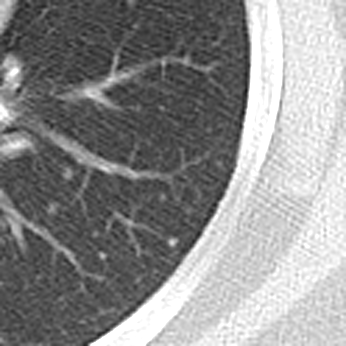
Thoracic CT, enlarged axial slice, lung window.
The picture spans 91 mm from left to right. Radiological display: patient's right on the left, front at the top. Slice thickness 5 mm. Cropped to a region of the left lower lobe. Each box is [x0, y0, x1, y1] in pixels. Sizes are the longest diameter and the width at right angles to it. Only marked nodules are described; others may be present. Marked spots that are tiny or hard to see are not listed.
- Findings: This slice shows at least three nodules. (1) 0.5 x 0.3 cm lung nodule in the left lung, away from the chest wall, within [48, 199, 58, 216]. (2) 0.3 x 0.3 cm lung nodule in the left lung, away from the chest wall, within [64, 168, 74, 179]. (3) 0.3 x 0.2 cm lung nodule in the left lower lobe, within [169, 240, 180, 247].
- Impression: Multiple pulmonary nodules, up to 0.5 cm here.